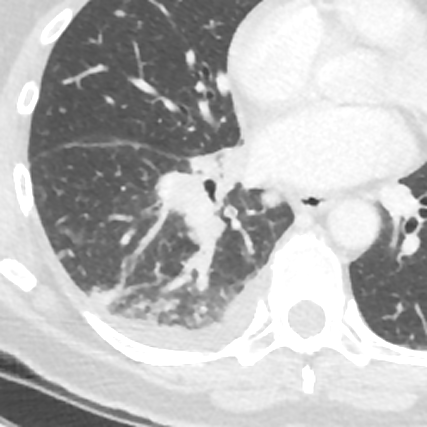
CT of the chest, series of three enlarged axial images, cranial to caudal, lung window settings.
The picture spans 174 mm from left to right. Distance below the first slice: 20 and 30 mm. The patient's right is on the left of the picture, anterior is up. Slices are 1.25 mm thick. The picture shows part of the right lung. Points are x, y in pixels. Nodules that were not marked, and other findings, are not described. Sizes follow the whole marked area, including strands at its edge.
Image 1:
This slice shows at least three lesions. (1) Group of merging nodules or irregular mass, 78 x 32 mm, in the right lung, at (165, 336). (2) Group of merging nodules or irregular mass, 61 x 33 mm, in the right lung, at (198, 195). (3) Lung nodule, 7 mm, in the right lung, at (271, 198).
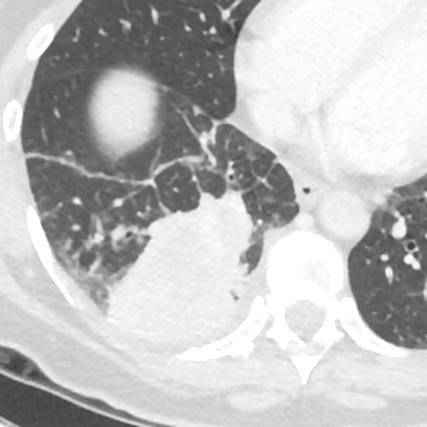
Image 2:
There are two pulmonary lesions on this slice. (1) Lung nodule, 5 mm, in the right lung, at (99, 238). (2) 74 x 48 mm solid mass in the right lung, at (182, 286).
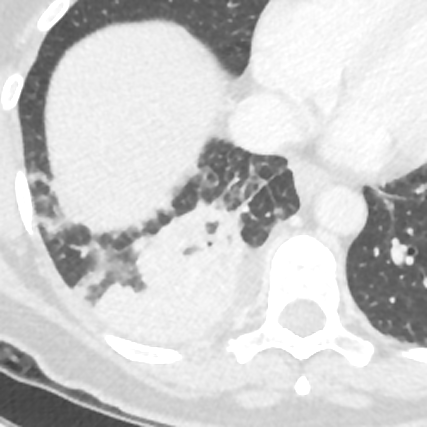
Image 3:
This slice shows a solid mass of about 77 x 48 mm in the right lung. It is of uniform soft-tissue density and hides the vessels within it.
Conclusion: Multiple pulmonary lesions in the right lung.